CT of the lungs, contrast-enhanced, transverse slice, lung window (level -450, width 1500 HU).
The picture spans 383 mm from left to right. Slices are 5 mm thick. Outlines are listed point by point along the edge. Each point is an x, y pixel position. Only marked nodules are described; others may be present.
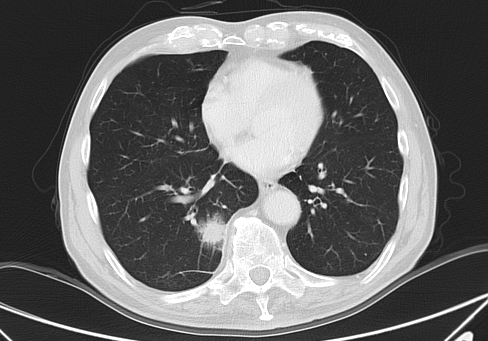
On this image: There is a mass in the right lower lobe, posterior, measuring about 31 x 25 mm. Its outline runs through 217,212 209,218 203,218 202,221 198,224 197,228 199,231 199,235 203,247 217,248 220,250 223,243 225,221 223,215 219,212.
Conclusion: Right lower lobe: mass, 31 mm.